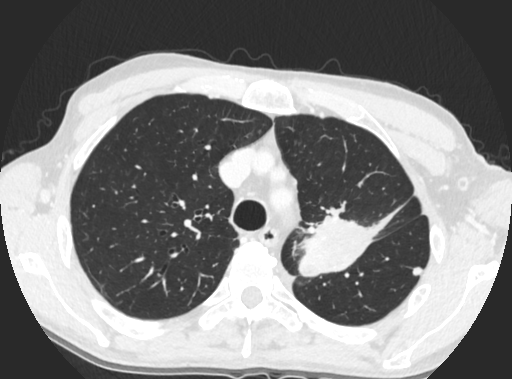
CT of the lungs, whole-chest slice followed by magnified views.
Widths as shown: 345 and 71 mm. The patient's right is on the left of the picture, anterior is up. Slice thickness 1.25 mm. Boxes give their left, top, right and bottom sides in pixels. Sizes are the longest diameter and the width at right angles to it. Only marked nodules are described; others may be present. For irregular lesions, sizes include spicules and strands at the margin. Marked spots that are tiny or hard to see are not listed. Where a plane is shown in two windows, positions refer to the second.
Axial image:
This slice shows at least two lesions. (1) Irregular mass or group of merging nodules, 74 x 38 mm, in the left upper lobe, against the mediastinum or hilum, within left=302, top=210, right=394, bottom=276. (2) 8 mm solid pulmonary nodule in the upper zone of the left lung, posteriorly, in contact with the chest wall pleura, within left=412, top=266, right=423, bottom=276.
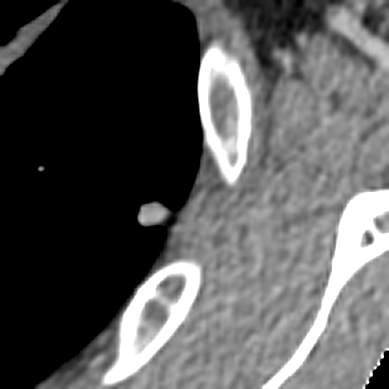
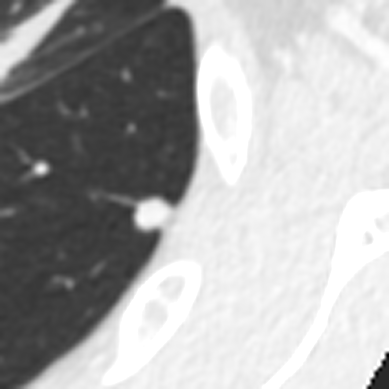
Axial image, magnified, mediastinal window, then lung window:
A solid pulmonary nodule is seen in the upper zone of the left lung, in contact with the chest wall pleura; it measures about 8 mm on this slice. It is dense throughout, with no ground-glass part. Location on the image: left=132, top=195, right=175, bottom=234.
Impression: These slices show multiple lesions in the left lung.